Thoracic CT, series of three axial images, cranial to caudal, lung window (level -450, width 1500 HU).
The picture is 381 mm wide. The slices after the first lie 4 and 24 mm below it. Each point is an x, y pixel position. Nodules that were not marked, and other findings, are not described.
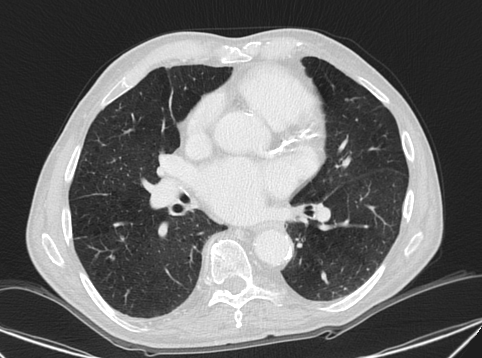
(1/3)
A nodule is seen in the right lung, posteriorly, away from the chest wall; it measures about 7 x 5 mm on this slice. It lies at (112, 257).
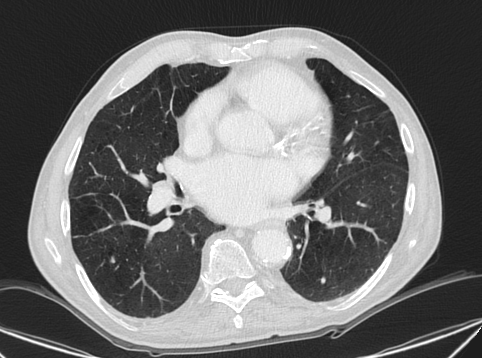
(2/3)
About 6 x 4 mm here. It lies at (113, 260).
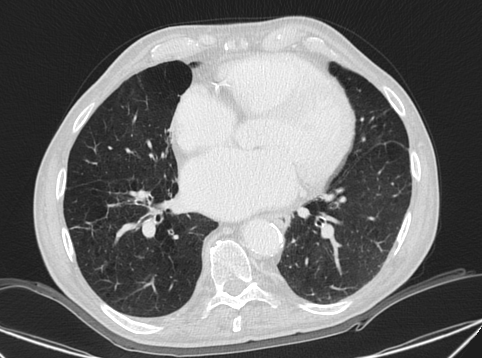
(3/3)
No nodule is marked on this slice.
IMPRESSION: Nodule in the right lung, up to 7 mm on these images.